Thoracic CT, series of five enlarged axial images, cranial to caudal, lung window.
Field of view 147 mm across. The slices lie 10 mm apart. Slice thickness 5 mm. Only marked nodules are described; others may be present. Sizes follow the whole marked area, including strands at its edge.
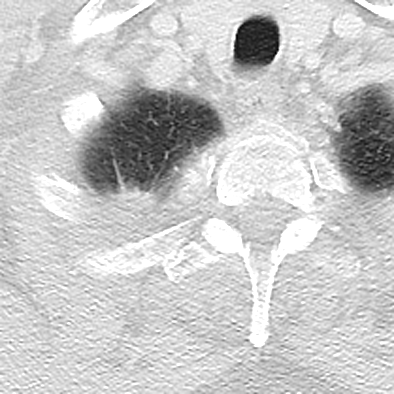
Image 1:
There is a solid mass in the lung, measuring about 1.8 x 0.8 cm.
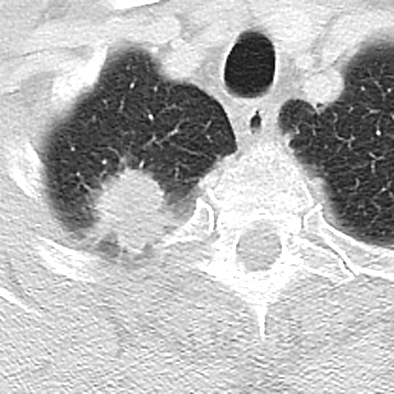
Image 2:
It measures about 4.2 x 3.4 cm on this slice. It is of uniform soft-tissue density and hides the vessels within it.
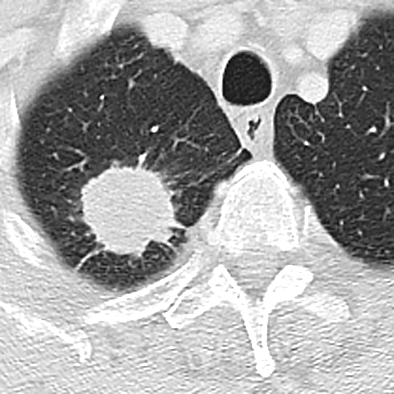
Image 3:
About 4.8 x 4.2 cm here.
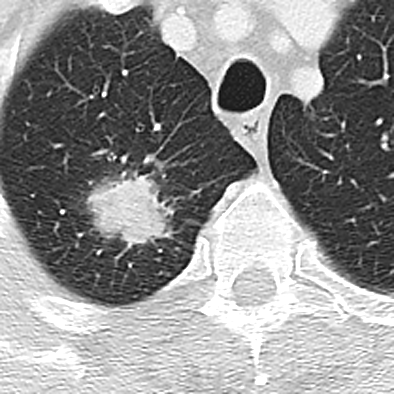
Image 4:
About 3.4 x 2.9 cm here.
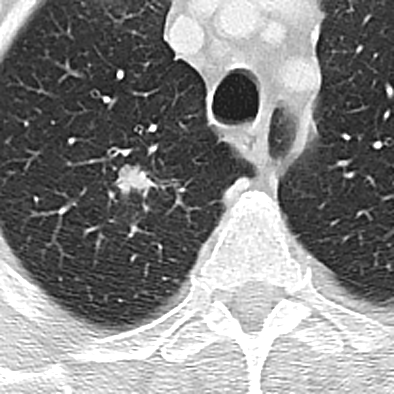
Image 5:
The mass measures about 1.6 x 1.0 cm here.
Summary: Solid mass in the lung, up to 4.8 cm on these images.